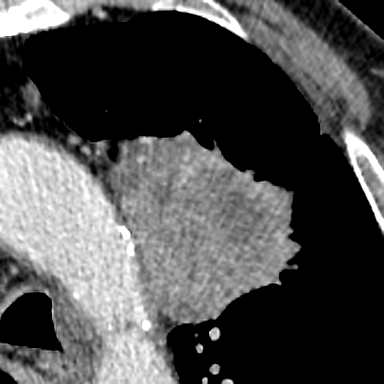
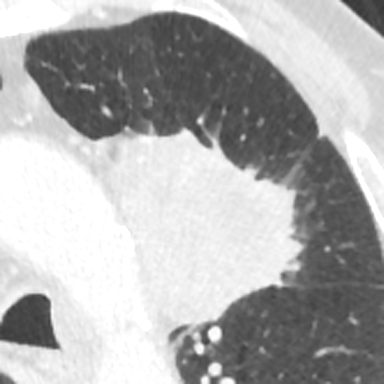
Thoracic CT, enlarged axial image, shown in a soft-tissue window and a lung window.
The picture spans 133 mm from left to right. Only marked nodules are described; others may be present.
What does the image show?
This slice shows a solid mass of about 82 x 60 mm in the lung, abutting the mediastinal or hilar structures.
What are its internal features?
It is of uniform soft-tissue density and hides the vessels within it. On the soft-tissue window it remains visible, about 60 HU.